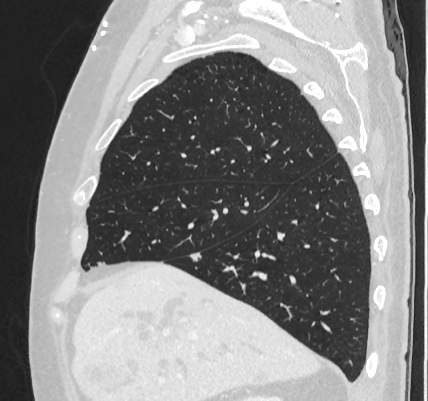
CT of the lungs, sagittal reconstruction, lung window.
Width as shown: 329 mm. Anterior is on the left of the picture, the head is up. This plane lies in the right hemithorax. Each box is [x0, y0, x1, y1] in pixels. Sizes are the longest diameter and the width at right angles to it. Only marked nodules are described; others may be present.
Solid nodule in the right lower zone, about 0.9 x 0.7 cm. Its bounding box is [190, 253, 201, 261].